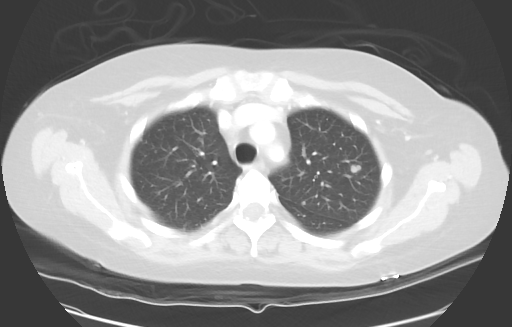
Thoracic CT, series of five axial images, cranial to caudal, lung window.
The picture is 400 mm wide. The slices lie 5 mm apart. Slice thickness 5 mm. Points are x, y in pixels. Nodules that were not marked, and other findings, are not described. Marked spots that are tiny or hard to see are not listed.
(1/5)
This slice shows at least three nodules. (1) Nodule, 0.4 x 0.3 cm, in the right upper lung, at (156, 151). (2) 0.4 x 0.3 cm nodule in the left upper zone, posteriorly, away from the chest wall, at (304, 203). (3) Nodule, 0.9 x 0.7 cm, in the left upper zone, at (354, 169).
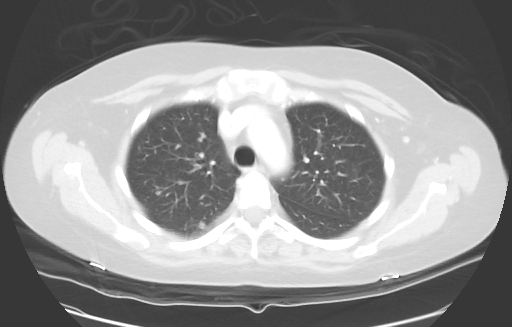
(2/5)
There are two pulmonary nodules on this slice. (1) Nodule, 0.6 x 0.4 cm, in the upper zone of the right lung, at (158, 193). (2) 0.7 x 0.6 cm nodule in the right upper lung, posteriorly, against the mediastinum or hilum, at (202, 225).
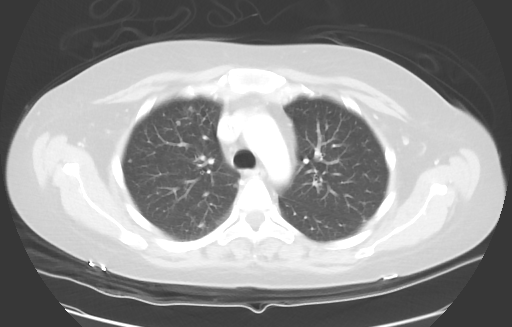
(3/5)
There are six pulmonary nodules on this slice. (1) 0.4 x 0.4 cm nodule in the right upper lung, subpleural, at (130, 161). (2) Nodule, 0.3 x 0.3 cm, in the right upper zone, anteriorly, subpleural, at (164, 115). (3) Nodule, 0.4 x 0.3 cm, in the right upper zone, anteriorly, surrounded by aerated lung, at (178, 122). (4) 0.6 x 0.4 cm nodule in the right upper lung, anterior, subpleural, at (192, 109). (5) 0.5 x 0.4 cm nodule in the upper zone of the right lung, posteriorly, at (202, 225). (6) Nodule, 0.4 x 0.4 cm, in the right upper zone, abutting the mediastinal or hilar structures, at (235, 186).
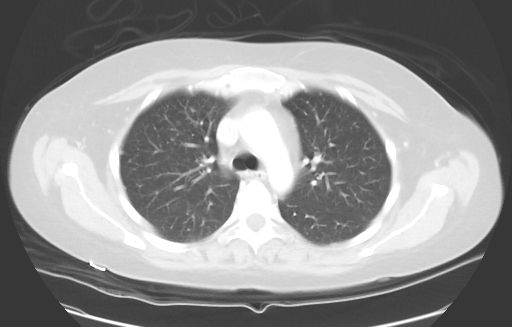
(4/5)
Two nodules are seen on this slice. (1) 0.3 x 0.3 cm nodule in the right lung, at (121, 152). (2) 0.4 x 0.3 cm nodule in the right upper lung, close to the pleura, at (130, 161).
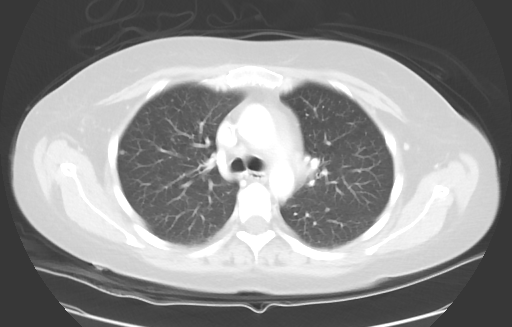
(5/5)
Two nodules are seen on this slice. (1) Nodule, 0.6 x 0.5 cm, in the right lung, abutting the pleura, at (123, 151). (2) 0.4 x 0.3 cm nodule in the right lung, anterior, subpleural, at (173, 100).
Impression: These slices show multiple nodules in both lungs.